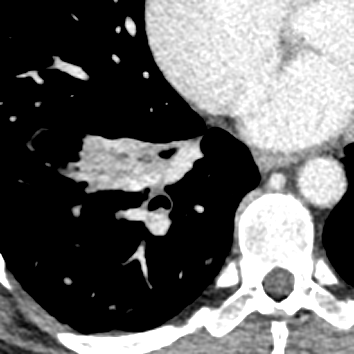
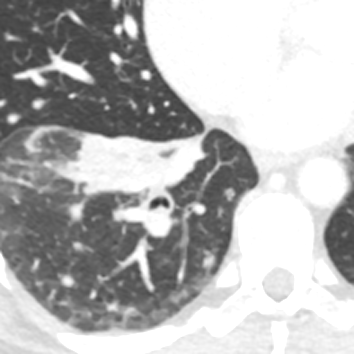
CT of the chest, magnified axial slice, shown in a soft-tissue window and a lung window.
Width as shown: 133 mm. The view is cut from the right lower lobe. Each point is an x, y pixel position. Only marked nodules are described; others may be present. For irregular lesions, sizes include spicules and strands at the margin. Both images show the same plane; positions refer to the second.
This slice shows at least six lesions. (1) Pulmonary nodule, 6 x 4 mm, in the right lung, away from the chest wall, at (13, 120). (2) 6 mm pulmonary nodule in the right lung, close to the pleura, at (68, 282). (3) 8 x 6 mm pulmonary nodule in the right lung, away from the chest wall, at (76, 209). (4) 4 mm pulmonary nodule in the right lung, at (79, 247). (5) Group of merging nodules or irregular mass, 67 x 28 mm, in the right lower lobe, at (107, 165). (6) 7 x 5 mm pulmonary nodule in the right lung, at (210, 262).